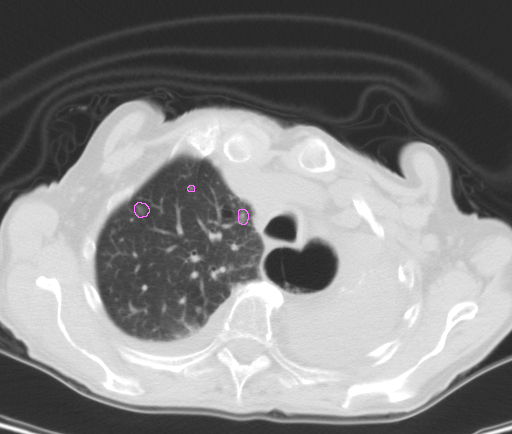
CT of the chest, non-contrast, axial slice, lung window (level -500, width 1500 HU).
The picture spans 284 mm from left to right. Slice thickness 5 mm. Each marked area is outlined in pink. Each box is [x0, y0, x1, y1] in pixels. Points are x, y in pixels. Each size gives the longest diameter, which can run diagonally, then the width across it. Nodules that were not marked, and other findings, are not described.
FINDINGS: This slice shows three pulmonary nodules. (1) Nodule, 8 mm, in the right lung, anterior, subpleural, within [135, 203, 148, 216]. (2) Nodule, 3 mm, anterior, surrounded by aerated lung, at (191, 188). (3) Nodule, 8 x 6 mm, within [239, 210, 247, 223].
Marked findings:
Multiple pulmonary nodules, up to 8 mm here.